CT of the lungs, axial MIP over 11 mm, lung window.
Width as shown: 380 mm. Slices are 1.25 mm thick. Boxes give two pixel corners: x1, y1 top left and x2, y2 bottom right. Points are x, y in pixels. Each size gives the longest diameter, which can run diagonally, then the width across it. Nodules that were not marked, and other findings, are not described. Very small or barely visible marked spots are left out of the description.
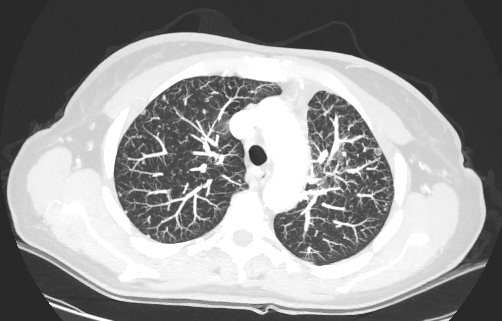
FINDINGS: This projection shows at least five nodules. (1) Nodule, 0.6 x 0.5 cm, in the upper zone of the right lung, anteriorly, within x1=140 y1=109 x2=147 y2=115. (2) Nodule, 0.4 x 0.4 cm, in the upper zone of the right lung, posteriorly, at (149, 236). (3) Nodule, 0.5 x 0.4 cm, in the right upper zone, anteriorly, at (164, 96). (4) Nodule, 0.4 x 0.4 cm, in the right upper lung, anterior, at (207, 100). (5) 0.8 x 0.7 cm nodule in the left upper lung, within x1=374 y1=148 x2=382 y2=156.
Impression: Multiple pulmonary nodules in both lungs, up to 0.8 cm here.